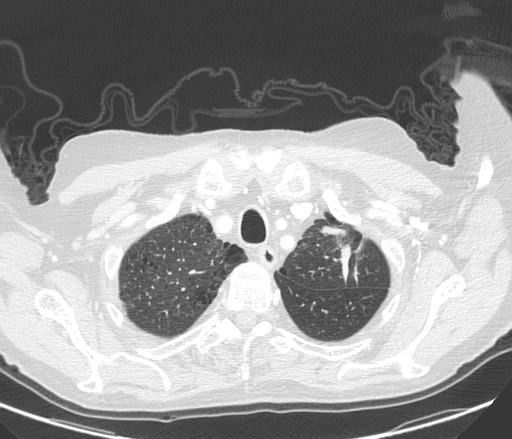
Chest CT with intravenous contrast, five axial slices from top to bottom, lung window settings.
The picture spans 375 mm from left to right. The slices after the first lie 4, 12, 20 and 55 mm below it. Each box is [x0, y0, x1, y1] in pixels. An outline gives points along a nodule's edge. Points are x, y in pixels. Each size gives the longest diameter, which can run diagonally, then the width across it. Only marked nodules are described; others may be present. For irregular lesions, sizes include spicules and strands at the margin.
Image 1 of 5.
Elongated opacity in the left upper lung, about 2.4 x 0.6 cm. Position: [341, 247, 349, 279].
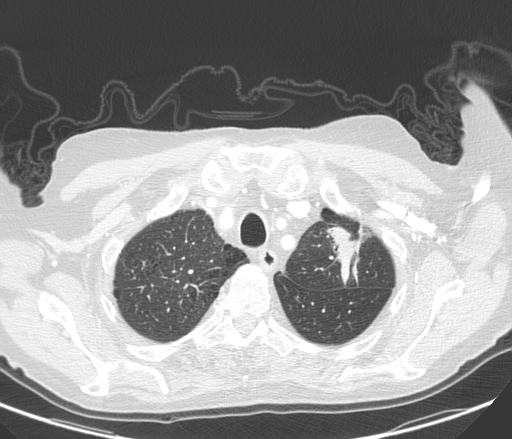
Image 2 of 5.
About 4.2 x 2.0 cm here. It is dense throughout, with no ground-glass part. Its outline runs through 332,228 328,232 339,247 338,260 341,264 341,272 345,283 349,274 349,259 352,253 357,251 358,242 349,242 350,234 340,228.
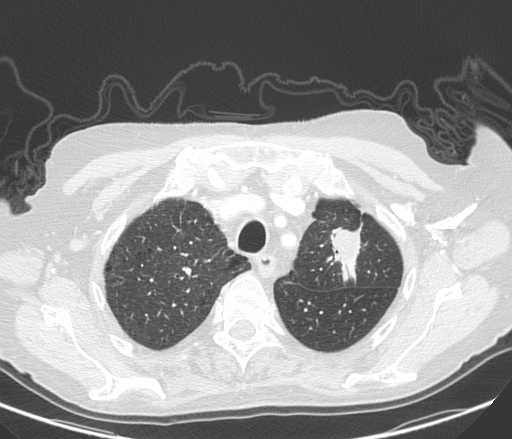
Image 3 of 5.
The mass measures about 4.0 x 2.6 cm here. It lies within [331, 228, 360, 279].
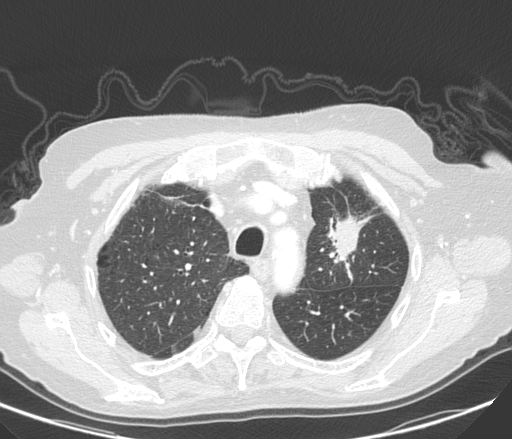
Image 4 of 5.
The mass measures about 3.3 x 2.0 cm here. Position: [331, 216, 360, 259].
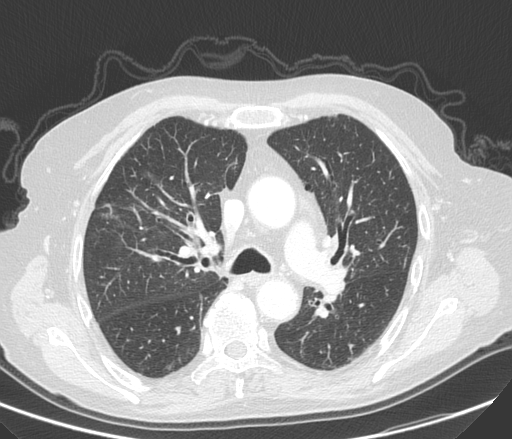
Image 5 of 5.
No nodule is marked on this slice.
Summary: Solid mass in the left upper lung, up to 4.2 cm on these images.